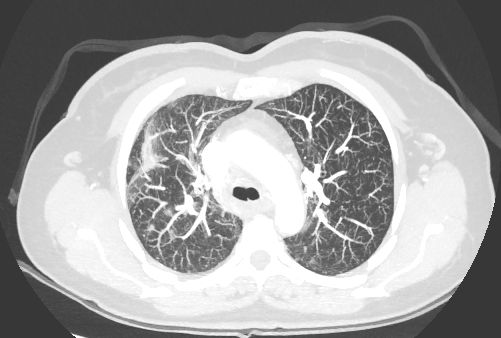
Thoracic CT, contrast-enhanced, axial MIP over 11 mm, lung window.
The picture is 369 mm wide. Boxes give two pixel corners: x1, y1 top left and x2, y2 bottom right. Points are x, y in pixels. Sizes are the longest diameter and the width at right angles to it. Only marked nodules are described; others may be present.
There are three pulmonary nodules on this projection. (1) 16 by 10 mm solid lesion in the right upper lobe, within x1=142 y1=155 x2=157 y2=174. (2) 5 mm nodule in the right upper zone, posterior, at (151, 228). (3) Nodule, 5 mm, in the right upper lobe, within x1=166 y1=211 x2=172 y2=217.